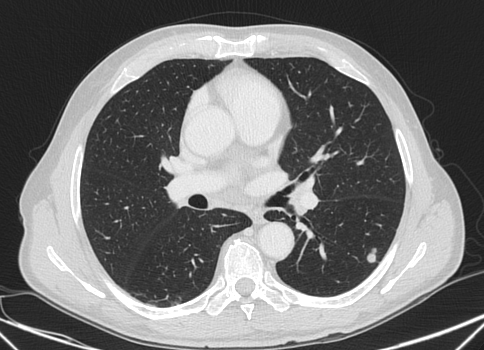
Chest CT, axial slice, lung window settings.
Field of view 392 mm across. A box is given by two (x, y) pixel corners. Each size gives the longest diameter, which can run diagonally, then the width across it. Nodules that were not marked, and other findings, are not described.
- Findings: This slice shows a solid nodule of about 14 by 8 mm in the left mid zone, posterior, close to the pleura.
- Position: It lies within (367, 248)-(376, 263).
- Impression: 14 mm solid nodule in the left mid zone.